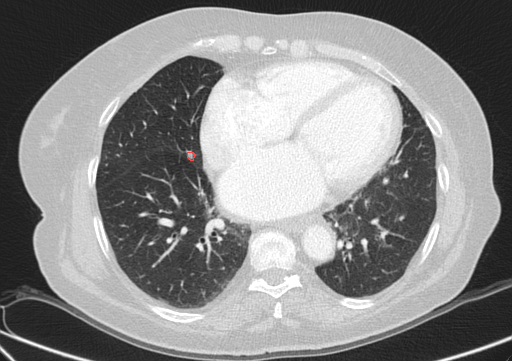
CT of the lungs with intravenous contrast, axial image, lung window (level -450, width 1500 HU).
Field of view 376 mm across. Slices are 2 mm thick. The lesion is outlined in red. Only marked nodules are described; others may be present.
Description: There is a nodule in the right lower lung, measuring about 5 mm.
Conclusion: 5 mm nodule in the right lower zone.